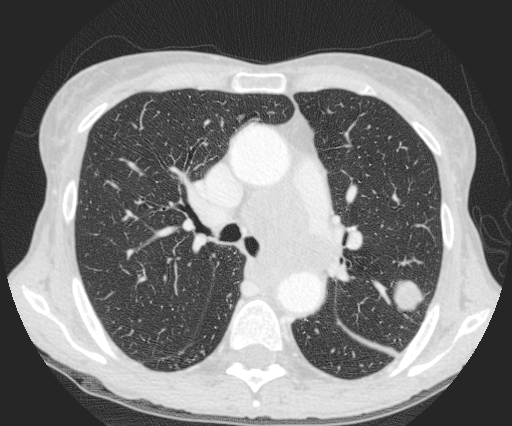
CT of the lungs, contrast-enhanced, series of four axial images, cranial to caudal, lung window settings.
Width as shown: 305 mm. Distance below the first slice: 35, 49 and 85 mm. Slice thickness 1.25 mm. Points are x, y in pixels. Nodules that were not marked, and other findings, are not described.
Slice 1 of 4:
Solid mass in the left mid zone, about 21 x 19 mm. It is larger on the slices below. Position: (407, 295).
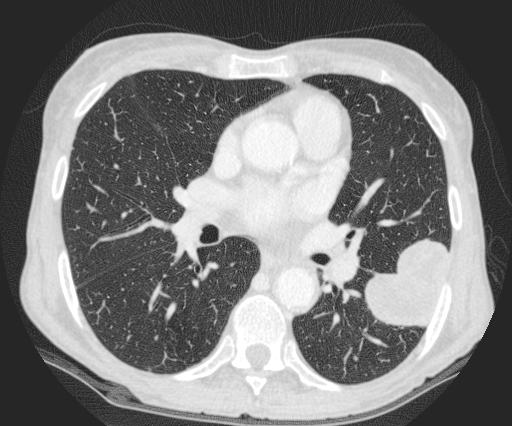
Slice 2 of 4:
Solid mass in the mid zone of the left lung, against the costal pleura, about 60 x 43 mm. It lies at (408, 299).
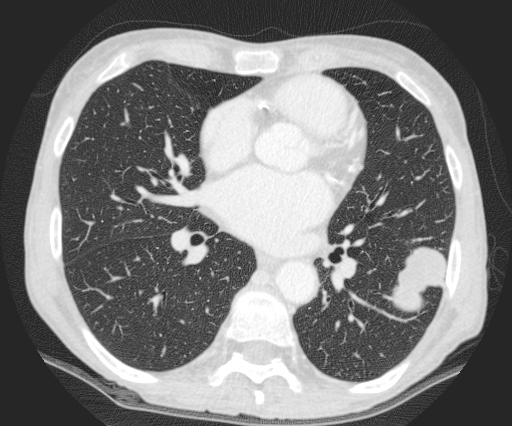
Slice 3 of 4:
This slice shows a solid mass of about 43 x 28 mm in the left mid lung. It is larger on the slices above. It lies at (425, 268).
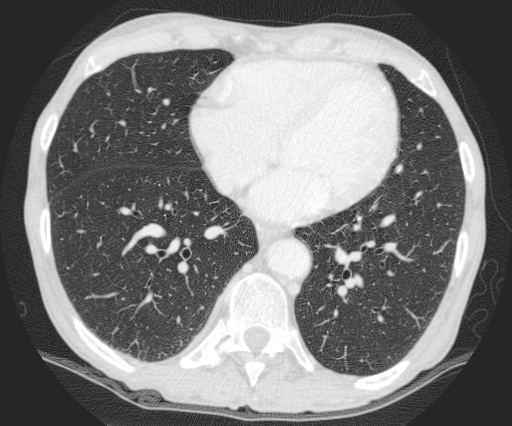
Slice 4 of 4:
No marked nodule on this slice.
Conclusion: Solid mass in the left mid zone. It measures 60 x 43 mm on its widest slice and 60 mm from top to bottom, volume about 70 mL.